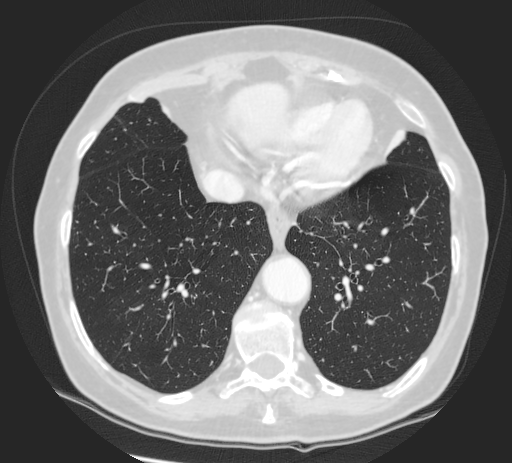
Thoracic CT, six axial slices from top to bottom, lung window settings.
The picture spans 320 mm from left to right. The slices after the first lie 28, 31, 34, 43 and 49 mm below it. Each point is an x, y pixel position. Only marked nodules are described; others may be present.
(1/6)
No nodule is recorded at this level.
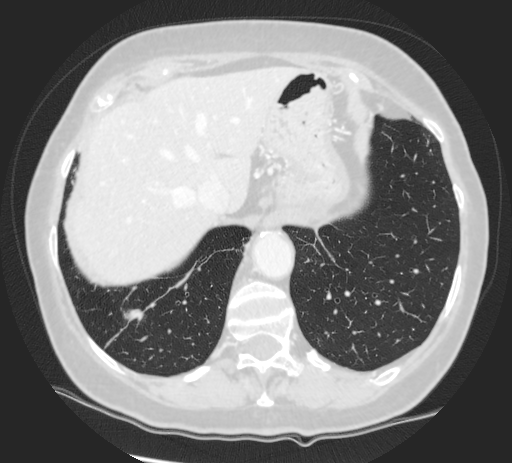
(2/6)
Solid nodule in the right basal zone, about 14 by 10 mm. It is larger on the slices below. Location on the image: (132, 314).
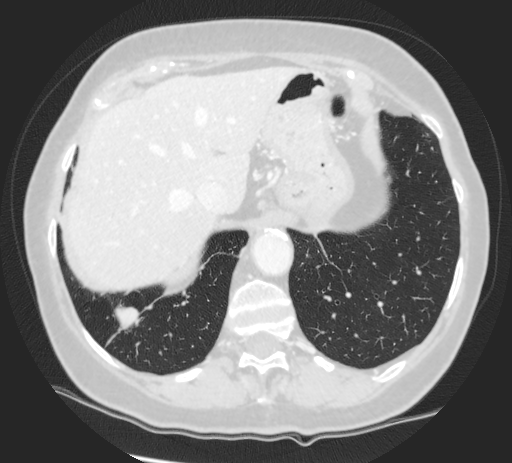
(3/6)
At this level it is about 20 by 17 mm. Position: (127, 317).
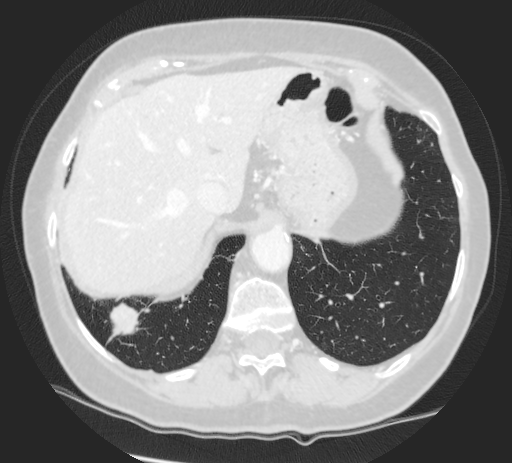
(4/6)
It measures about 30 by 22 mm on this slice. It is dense throughout, with no ground-glass part. It lies at (124, 320).
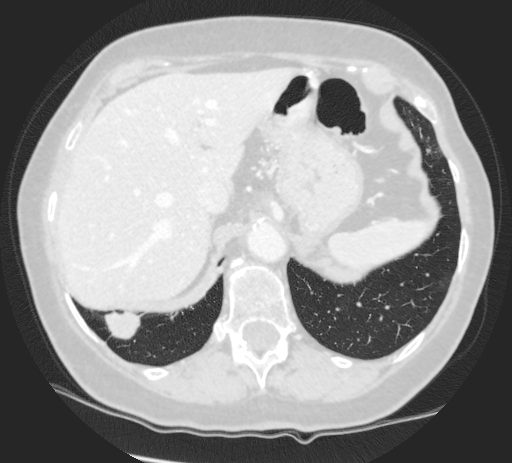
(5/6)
It measures about 23 by 19 mm on this slice. Location on the image: (123, 325).
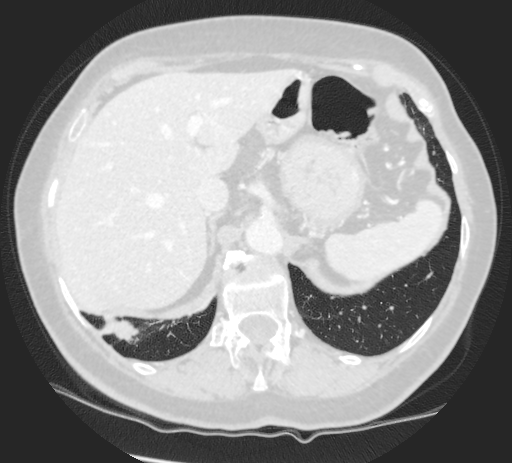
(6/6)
About 26 by 17 mm here. Position: (124, 331).
Conclusion: Solid nodule in the basal zone of the right lung. It is 30 by 22 mm at its widest and spans 25 mm craniocaudally.